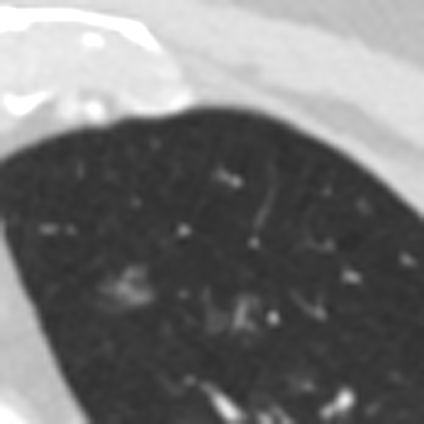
Thoracic CT, targeted transverse slice, lung window settings.
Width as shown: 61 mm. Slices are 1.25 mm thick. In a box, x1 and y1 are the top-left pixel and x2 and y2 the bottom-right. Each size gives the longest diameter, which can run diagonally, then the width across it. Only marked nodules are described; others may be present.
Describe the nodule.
A pure ground-glass nodule is seen in the lung; it measures about 5 mm on this slice.
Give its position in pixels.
Position: x1=122 y1=283 x2=155 y2=306.